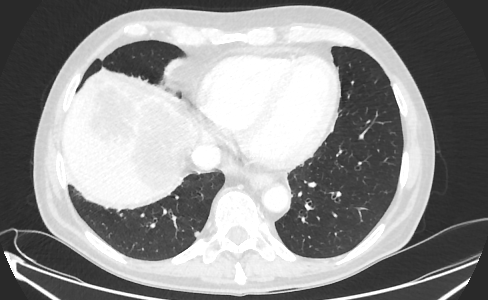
CT of the lungs, contrast-enhanced, whole-chest slice followed by magnified views.
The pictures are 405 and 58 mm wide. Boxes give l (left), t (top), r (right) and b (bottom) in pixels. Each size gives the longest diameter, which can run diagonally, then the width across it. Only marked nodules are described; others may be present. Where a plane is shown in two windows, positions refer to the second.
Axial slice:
Solid pulmonary nodule in the right basal lung, posterior, about 6 mm. It lies within l=194, t=231, r=200, b=238.
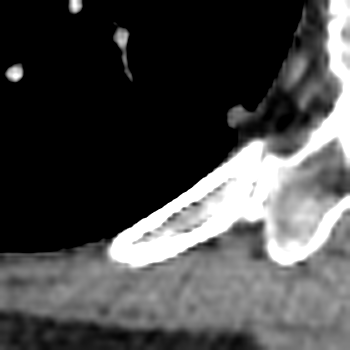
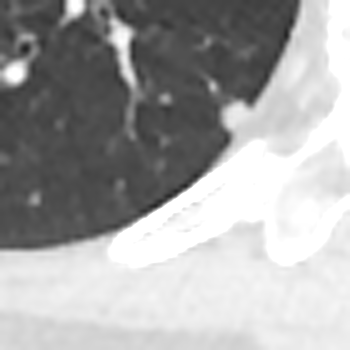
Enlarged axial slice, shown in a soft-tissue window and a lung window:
This slice shows a solid pulmonary nodule of about 6 mm in the right basal lung. Position: l=220, t=100, r=254, b=137.
IMPRESSION: Solid pulmonary nodule in the basal zone of the right lung, up to 6 mm on these images.